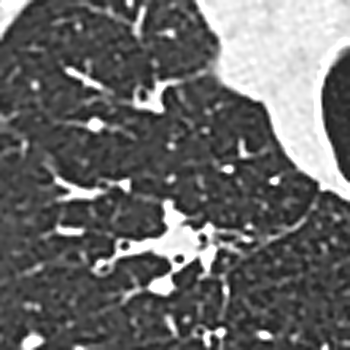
Thoracic CT, magnified axial image, lung window settings.
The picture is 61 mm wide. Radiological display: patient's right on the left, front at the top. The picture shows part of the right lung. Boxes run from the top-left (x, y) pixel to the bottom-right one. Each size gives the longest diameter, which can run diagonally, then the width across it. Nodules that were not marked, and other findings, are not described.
Findings: This slice shows a solid nodule of about 0.7 x 0.6 cm in the right lung, away from the chest wall. It is dense throughout, with no ground-glass part. Location on the image: (159, 226) to (199, 260).
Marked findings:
Solid nodule in the right lung, 0.7 cm.